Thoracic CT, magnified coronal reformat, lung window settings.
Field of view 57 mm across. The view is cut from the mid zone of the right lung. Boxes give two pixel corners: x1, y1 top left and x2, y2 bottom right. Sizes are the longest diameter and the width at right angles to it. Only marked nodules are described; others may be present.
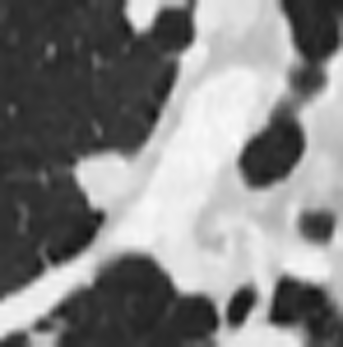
Solid lesion in the right mid zone, about 10 by 9 mm. Location on the image: x1=80 y1=151 x2=133 y2=203.